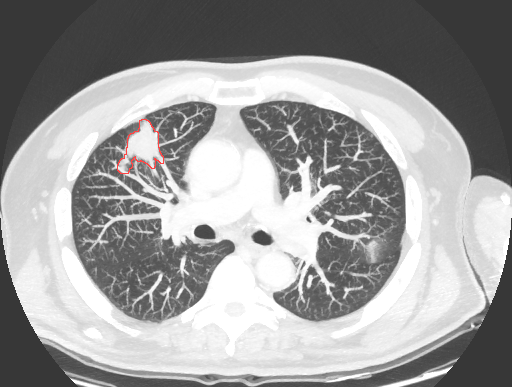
CT of the lungs, contrast-enhanced, axial MIP over 10 mm, lung window.
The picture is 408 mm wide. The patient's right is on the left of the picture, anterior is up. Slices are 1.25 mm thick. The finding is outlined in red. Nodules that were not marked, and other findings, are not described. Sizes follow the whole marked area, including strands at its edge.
This projection shows an irregular mass or group of merging nodules of about 46 by 33 mm in the right lung, anterior.